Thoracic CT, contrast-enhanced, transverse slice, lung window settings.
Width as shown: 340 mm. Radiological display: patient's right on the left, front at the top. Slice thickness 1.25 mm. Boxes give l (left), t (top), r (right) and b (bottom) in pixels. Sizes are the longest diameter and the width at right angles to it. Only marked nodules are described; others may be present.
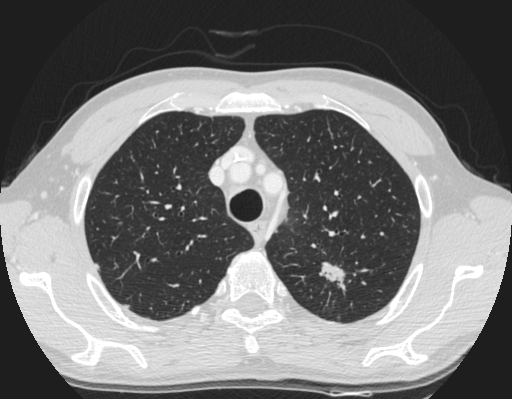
On this image: A solid nodule is seen in the upper zone of the left lung, posterior; it measures about 16 by 10 mm on this slice. Position: l=322, t=265, r=343, b=281.